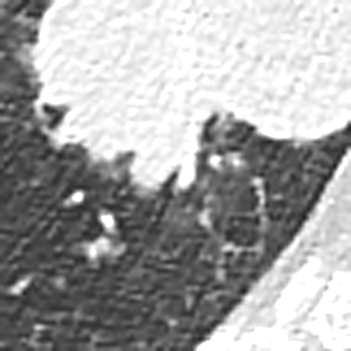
CT of the lungs, magnified axial image, lung window.
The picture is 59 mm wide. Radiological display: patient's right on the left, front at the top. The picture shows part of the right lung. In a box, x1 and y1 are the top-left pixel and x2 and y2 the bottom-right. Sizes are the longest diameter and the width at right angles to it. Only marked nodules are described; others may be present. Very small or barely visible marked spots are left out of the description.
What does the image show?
There is a lung nodule in the right lung, measuring about 0.3 x 0.3 cm.
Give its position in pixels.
Location on the image: x1=95 y1=243 x2=112 y2=257.